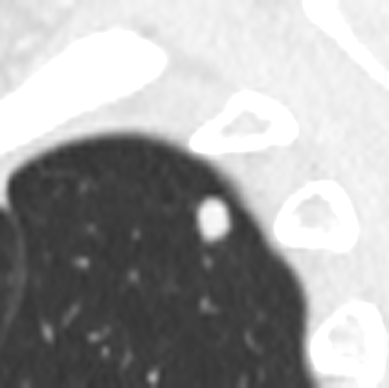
CT of the lungs, magnified sagittal reconstruction, lung window.
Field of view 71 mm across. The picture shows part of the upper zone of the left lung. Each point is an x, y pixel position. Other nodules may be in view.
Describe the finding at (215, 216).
Solid lung nodule in the upper zone of the left lung, about 6 mm.